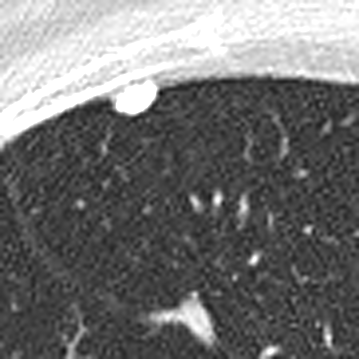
CT of the lungs, magnified axial image, lung window settings.
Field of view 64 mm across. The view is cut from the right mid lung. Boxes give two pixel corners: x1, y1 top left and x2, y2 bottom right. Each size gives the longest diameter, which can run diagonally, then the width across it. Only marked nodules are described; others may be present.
- Findings: There is a densely calcified pulmonary nodule in the mid zone of the right lung, abutting the pleura, measuring about 0.8 x 0.6 cm.
- Appearance: It is much denser than soft tissue, in keeping with calcification.
- Position: Its bounding box is x1=114 y1=83 x2=157 y2=117.
- Impression: 0.8 cm densely calcified pulmonary nodule in the mid zone of the right lung.